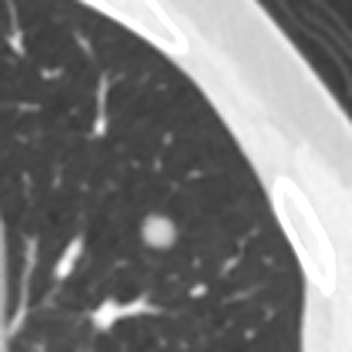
CT of the lungs, five magnified axial slices from top to bottom, lung window settings.
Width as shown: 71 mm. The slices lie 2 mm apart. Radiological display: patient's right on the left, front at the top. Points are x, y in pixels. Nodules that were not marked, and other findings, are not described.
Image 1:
This slice shows a solid nodule of about 8 mm in the lung. Position: (160, 235).
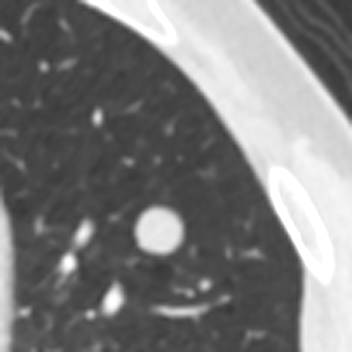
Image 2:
This slice shows a solid nodule of about 9 mm in the lung, surrounded by aerated lung. It is dense throughout, with no ground-glass part. Location on the image: (160, 232).
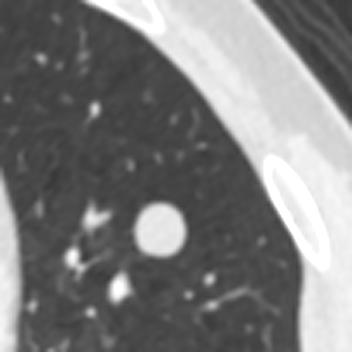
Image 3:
This slice shows a round solid nodule of about 10 x 9 mm in the lung, surrounded by aerated lung.
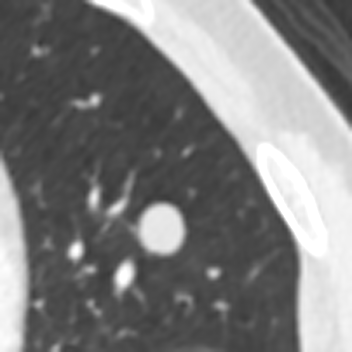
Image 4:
There is a rounded solid nodule in the lung, away from the chest wall, measuring about 9 mm. It lies at (162, 229).
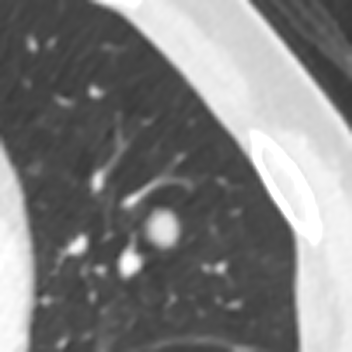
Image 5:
A solid nodule is seen in the lung; it measures about 4 mm on this slice. This slice passes near its lower edge. It lies at (165, 229).
Summary: Solid nodule in the lung. It is 10 x 9 mm at its widest and spans 9 mm craniocaudally.